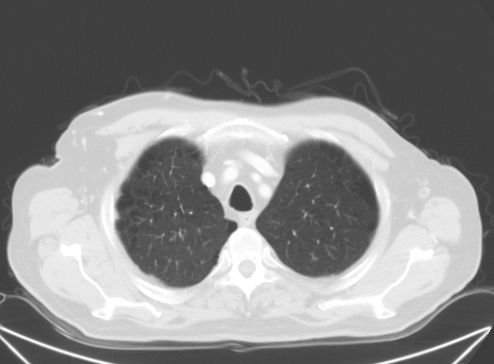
Chest CT, contrast-enhanced, series of four axial images, cranial to caudal, lung window.
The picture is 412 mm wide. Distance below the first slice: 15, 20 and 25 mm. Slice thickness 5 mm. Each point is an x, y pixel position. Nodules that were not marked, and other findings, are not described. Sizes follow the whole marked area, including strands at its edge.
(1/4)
No nodule is recorded at this level.
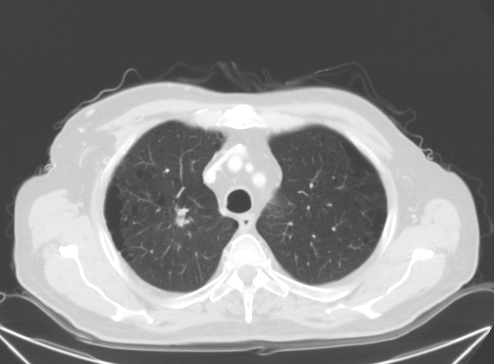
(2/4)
A solid mass is seen in the right upper zone; it measures about 1.6 x 1.4 cm on this slice. Location on the image: (180, 220).
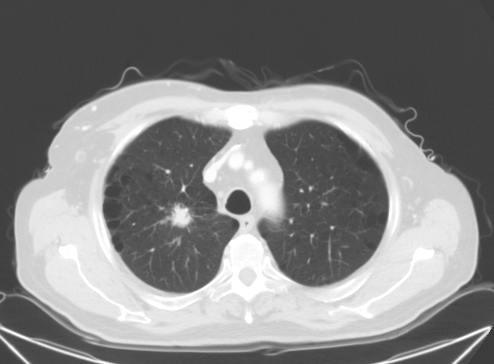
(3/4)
At this level it is about 1.7 x 1.6 cm. Position: (181, 217).
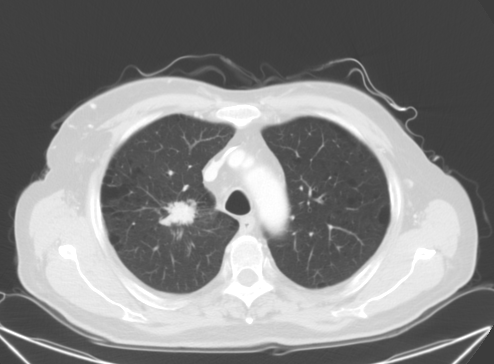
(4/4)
The mass measures about 3.1 x 2.0 cm here. It is of uniform soft-tissue density and hides the vessels within it. Position: (181, 213).
Impression: Solid mass in the upper zone of the right lung, up to 3.1 cm on these images.